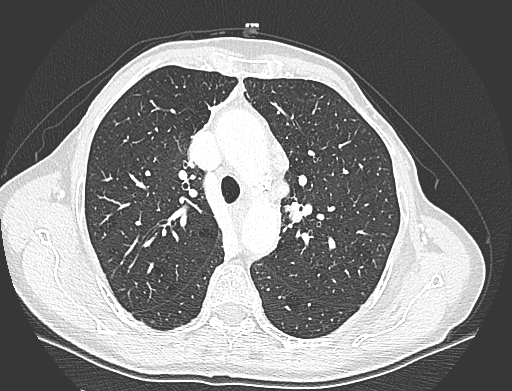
Thoracic CT, contrast-enhanced, axial slice, lung window (level -600, width 1500 HU).
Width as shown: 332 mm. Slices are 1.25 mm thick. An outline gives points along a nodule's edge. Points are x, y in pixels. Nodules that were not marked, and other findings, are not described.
There is a solid nodule in the left upper lung, measuring about 1.4 x 0.9 cm. Outline: (286, 206) (285, 211) (290, 212) (290, 218) (293, 222) (299, 222) (302, 218) (303, 213) (296, 211) (289, 206).